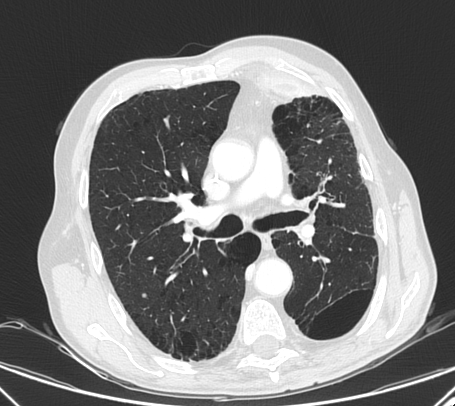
CT of the lungs, transverse slice at the level of the middle lung zones, lung window settings.
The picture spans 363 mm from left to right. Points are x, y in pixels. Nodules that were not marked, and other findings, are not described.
- Findings: There is a nodule in the right mid lung, posteriorly, measuring about 4 mm.
- Position: (144, 295).